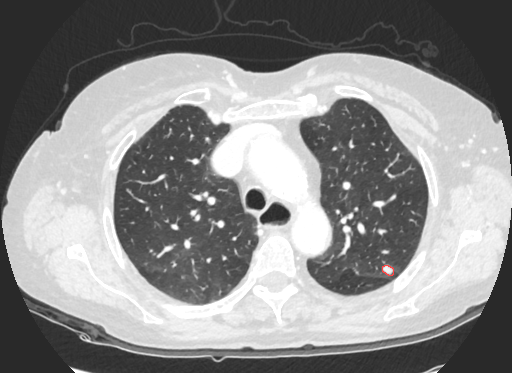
CT of the lungs, contrast-enhanced, axial image, lung window (level -550, width 1400 HU).
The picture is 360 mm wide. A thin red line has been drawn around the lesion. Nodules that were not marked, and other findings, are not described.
{"findings": "This slice shows a solid nodule of about 8 x 5 mm in the upper zone of the left lung, posteriorly, peripheral.", "impression": "8 mm solid nodule in the upper zone of the left lung."}